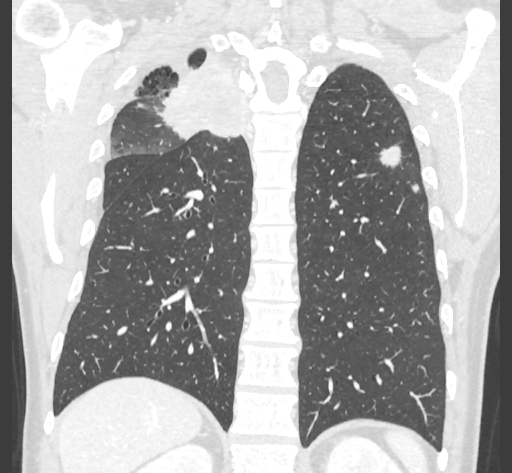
Thoracic CT, coronal reformat, lung window (level -600, width 1600 HU).
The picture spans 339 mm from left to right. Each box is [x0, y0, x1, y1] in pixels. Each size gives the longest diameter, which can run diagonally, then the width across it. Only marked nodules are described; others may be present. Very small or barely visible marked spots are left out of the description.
Description: At least three nodules are seen on this plane. (1) 5 mm nodule in the left mid lung, within [331, 201, 337, 206]. (2) Solid nodule, 15 x 14 mm, in the left lung, within [381, 147, 401, 165]. (3) Nodule, 5 mm, in the mid zone of the left lung, within [412, 186, 419, 191].
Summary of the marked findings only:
Multiple pulmonary nodules in the left lung, up to 15 mm here.